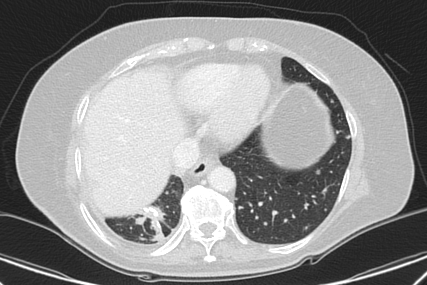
CT of the chest, axial slice, lung window settings.
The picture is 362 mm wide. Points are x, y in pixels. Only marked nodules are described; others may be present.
Three nodules are seen on this slice. (1) 5 mm nodule in the left lower lung, at (318, 172). (2) Nodule, 4 mm, in the left lower lung, anterior, close to the pleura, at (332, 101). (3) Nodule, 5 by 3 mm, in the left lower lung, abutting the pleura, at (349, 137).